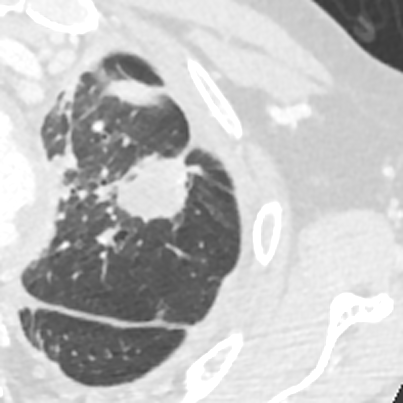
CT of the lungs, series of eight enlarged axial images, cranial to caudal, lung window (level -600, width 1600 HU).
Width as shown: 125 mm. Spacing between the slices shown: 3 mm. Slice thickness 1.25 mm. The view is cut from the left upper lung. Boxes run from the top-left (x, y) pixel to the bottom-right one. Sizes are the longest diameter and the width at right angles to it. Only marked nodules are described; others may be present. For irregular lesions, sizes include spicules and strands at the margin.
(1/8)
There is a solid mass in the left upper zone, measuring about 26 by 20 mm. It lies within (117, 156) to (197, 219).
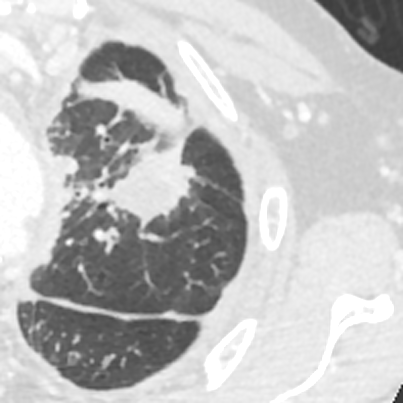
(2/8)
At this level it is about 30 by 22 mm. It is of uniform soft-tissue density and hides the vessels within it. Its bounding box is (108, 140) to (193, 226).
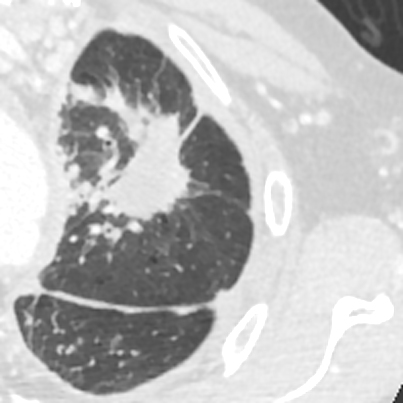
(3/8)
About 35 by 20 mm here. Position: (106, 117) to (187, 219).
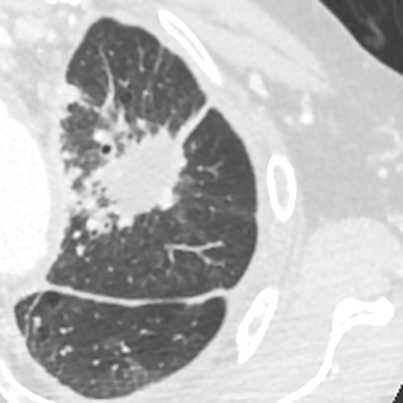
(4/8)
The mass measures about 31 by 22 mm here. Location on the image: (98, 131) to (183, 218).
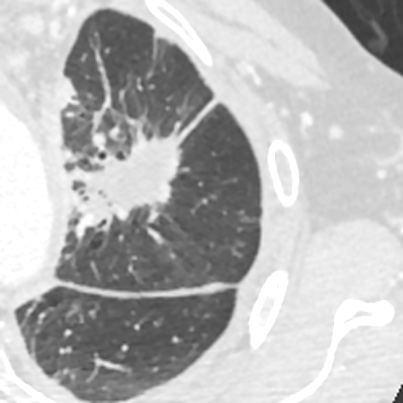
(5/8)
At this level it is about 30 by 22 mm. It lies within (92, 133) to (179, 212).
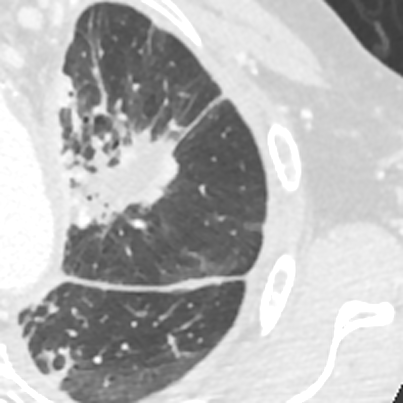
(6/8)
At this level it is about 34 by 23 mm. Position: (86, 132) to (177, 214).
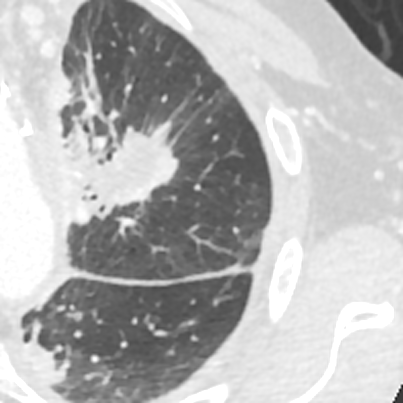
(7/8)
At this level it is about 31 by 22 mm. It lies within (86, 125) to (177, 206).
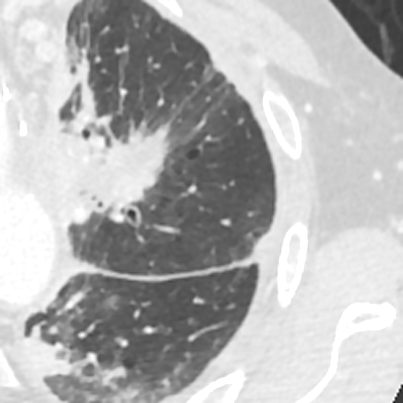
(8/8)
It measures about 31 by 19 mm on this slice. Position: (78, 131) to (165, 213).
Conclusion: Solid mass in the upper zone of the left lung, up to 35 mm on these images.